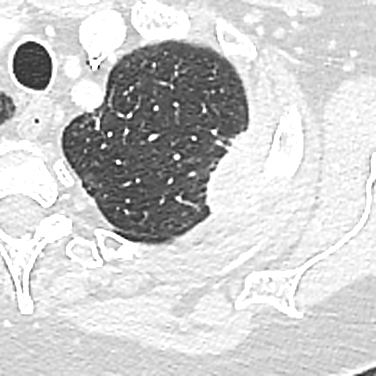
Chest CT, series of five magnified axial images, cranial to caudal, lung window.
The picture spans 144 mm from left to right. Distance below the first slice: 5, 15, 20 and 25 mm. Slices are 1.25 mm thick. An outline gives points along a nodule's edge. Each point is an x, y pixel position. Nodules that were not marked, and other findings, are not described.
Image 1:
This slice shows an elongated, band-like lesion of about 33 x 10 mm in the lung. It is larger on the slices below. Outline: (247, 132) (234, 136) (227, 154) (207, 186) (207, 202) (212, 210) (232, 189) (245, 165) (248, 154).
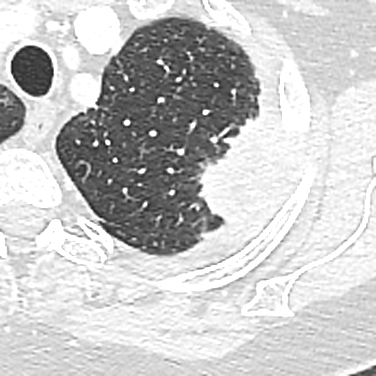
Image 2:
The mass measures about 42 x 17 mm here. It is larger on the slices below. Its outline runs through (260, 115) (249, 117) (240, 126) (238, 132) (229, 141) (222, 159) (215, 162) (203, 178) (199, 195) (210, 210) (221, 217) (230, 210) (254, 165) (263, 133) (263, 121).
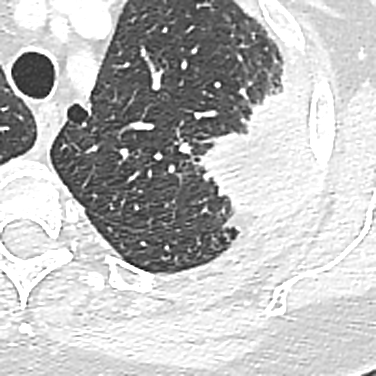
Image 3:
At this level it is about 68 x 30 mm. Its edge follows (288, 67) (283, 72) (279, 89) (254, 107) (244, 130) (218, 141) (203, 159) (210, 180) (229, 204) (229, 217) (223, 232) (245, 230) (267, 206) (273, 193) (293, 117) (295, 81).
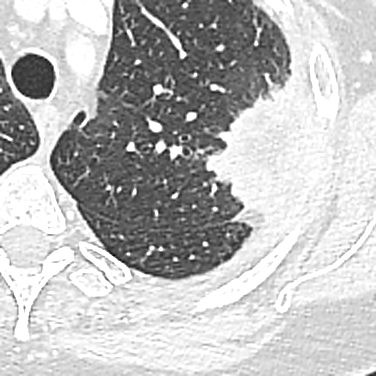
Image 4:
At this level it is about 64 x 33 mm. Its outline runs through (295, 68) (221, 136) (225, 149) (210, 158) (207, 168) (218, 182) (231, 188) (241, 207) (236, 221) (249, 228) (263, 221) (278, 199) (304, 140) (304, 84).
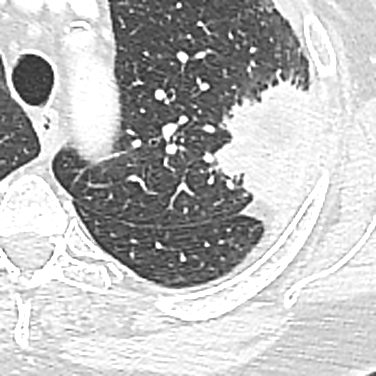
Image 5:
It measures about 56 x 36 mm on this slice. It is of uniform soft-tissue density and hides the vessels within it. Its edge follows (292, 84) (243, 97) (230, 108) (223, 126) (231, 143) (216, 154) (225, 176) (242, 178) (249, 198) (243, 213) (265, 226) (295, 195) (312, 146) (312, 98).
Summary: Solid mass in the lung, up to 68 mm on these images.